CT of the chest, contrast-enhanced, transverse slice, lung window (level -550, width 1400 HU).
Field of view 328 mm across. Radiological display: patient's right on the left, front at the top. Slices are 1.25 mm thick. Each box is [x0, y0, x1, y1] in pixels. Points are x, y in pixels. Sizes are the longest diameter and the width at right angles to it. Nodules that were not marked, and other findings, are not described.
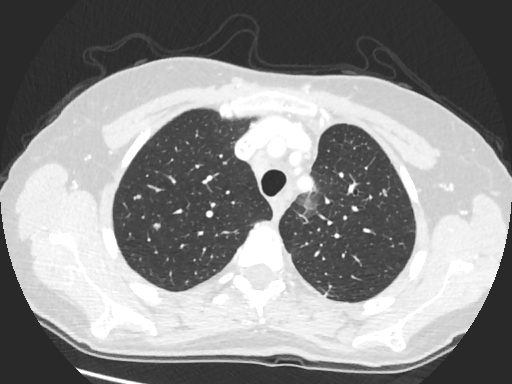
This slice shows three pulmonary nodules. (1) Nodule, 4 mm, in the right upper zone, at (139, 196). (2) 5 mm nodule in the right upper lobe, away from the chest wall, within [153, 223, 160, 230]. (3) Nodule, 3 mm, in the left upper lung, at (384, 191).